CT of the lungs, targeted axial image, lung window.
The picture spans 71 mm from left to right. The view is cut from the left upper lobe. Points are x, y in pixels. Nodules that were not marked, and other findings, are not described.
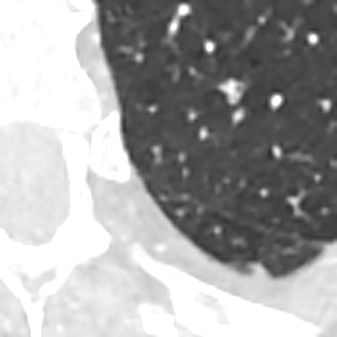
Solid nodule in the left upper lobe, about 0.5 x 0.4 cm. This slice passes near its upper edge. Location on the image: (235, 93).